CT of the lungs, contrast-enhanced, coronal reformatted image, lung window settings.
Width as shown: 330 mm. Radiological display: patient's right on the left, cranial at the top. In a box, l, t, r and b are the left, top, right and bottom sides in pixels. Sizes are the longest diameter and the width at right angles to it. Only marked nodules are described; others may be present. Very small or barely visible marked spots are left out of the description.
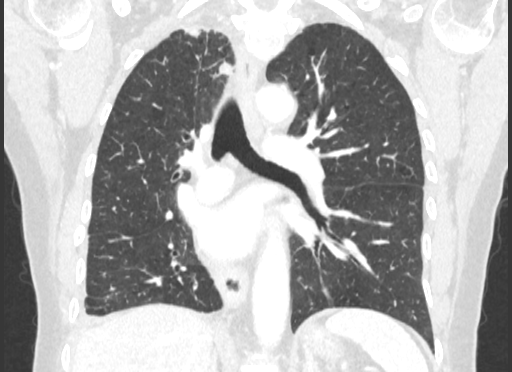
{"findings": "Solid pulmonary nodule in the right upper lobe, about 1.0 x 0.8 cm.", "appearance": "It is of uniform soft-tissue density and hides the vessels within it.", "position": "l=218, t=62, r=232, b=73.", "impression": "1.0 cm solid pulmonary nodule in the right upper lobe."}